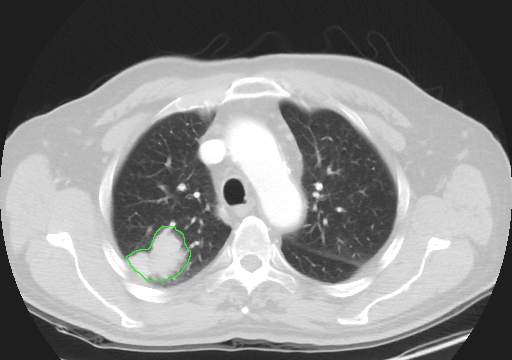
Chest CT, transverse slice, lung window settings.
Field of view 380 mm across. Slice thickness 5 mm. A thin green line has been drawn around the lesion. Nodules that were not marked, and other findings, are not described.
Findings: There is a solid mass in the upper zone of the right lung, posteriorly, in contact with the chest wall pleura, measuring about 4.7 x 3.9 cm. It is of uniform soft-tissue density and hides the vessels within it.